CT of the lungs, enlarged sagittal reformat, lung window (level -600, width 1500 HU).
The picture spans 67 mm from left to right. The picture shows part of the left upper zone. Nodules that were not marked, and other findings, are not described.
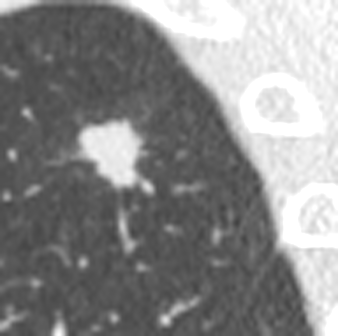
There is a solid pulmonary nodule in the upper zone of the left lung, measuring about 16 by 11 mm. It is of uniform soft-tissue density and hides the vessels within it.